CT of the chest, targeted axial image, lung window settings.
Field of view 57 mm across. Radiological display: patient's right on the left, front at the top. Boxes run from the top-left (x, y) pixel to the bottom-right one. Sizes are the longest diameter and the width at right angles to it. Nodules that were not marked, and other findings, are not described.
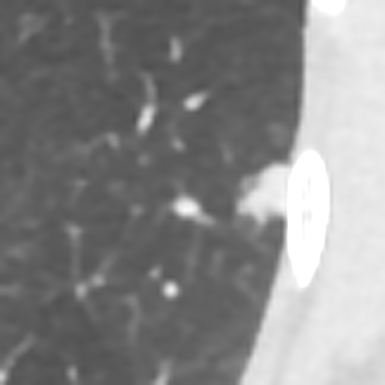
Solid nodule in the lung, about 11 x 7 mm. It is larger on the slices below. It lies within (238, 164) to (289, 222).